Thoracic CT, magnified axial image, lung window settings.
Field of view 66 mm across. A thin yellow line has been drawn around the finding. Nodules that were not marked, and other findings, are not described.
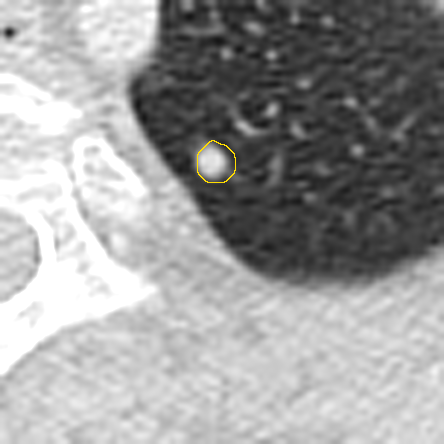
A nodule is seen in the lung; it measures about 0.6 x 0.5 cm on this slice.